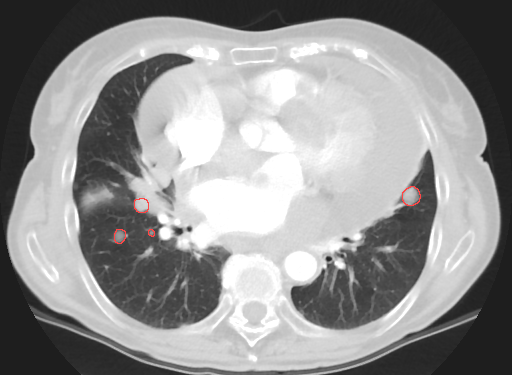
CT of the chest with intravenous contrast, transverse slice, lung window (level -450, width 1500 HU).
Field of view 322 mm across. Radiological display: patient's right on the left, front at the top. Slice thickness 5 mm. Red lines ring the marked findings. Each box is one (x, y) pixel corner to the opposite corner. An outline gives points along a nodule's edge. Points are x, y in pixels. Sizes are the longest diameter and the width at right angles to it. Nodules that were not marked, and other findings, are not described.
{"findings": "This slice shows four pulmonary nodules. (1) 0.8 x 0.6 cm pulmonary nodule in the right lung, within (115, 230) to (124, 242). (2) Solid pulmonary nodule, 0.9 x 0.8 cm, in the right mid lung, within (135, 199) to (147, 211). (3) 0.4 x 0.3 cm pulmonary nodule in the right lung, at (151, 232). (4) 1.2 x 1.1 cm pulmonary nodule in the left lung, close to the pleura, outline 413,187 407,189 403,193 403,199 408,204 416,202 419,197 417,190.", "impression": "Four pulmonary nodules in both lungs, the largest 1.2 cm on this slice."}